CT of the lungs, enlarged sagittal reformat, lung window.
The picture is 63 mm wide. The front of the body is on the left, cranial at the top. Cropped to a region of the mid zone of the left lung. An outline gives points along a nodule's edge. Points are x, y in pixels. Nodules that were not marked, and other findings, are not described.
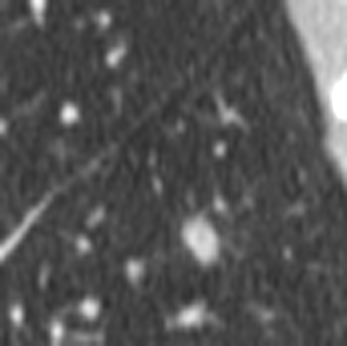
Description: A solid pulmonary nodule is seen in the left mid lung; it measures about 8 mm on this plane. It is dense throughout, with no ground-glass part. Outline: 186,227 185,240 193,257 219,256 222,240 215,226.
IMPRESSION: Solid pulmonary nodule in the mid zone of the left lung, mean diameter 8 mm.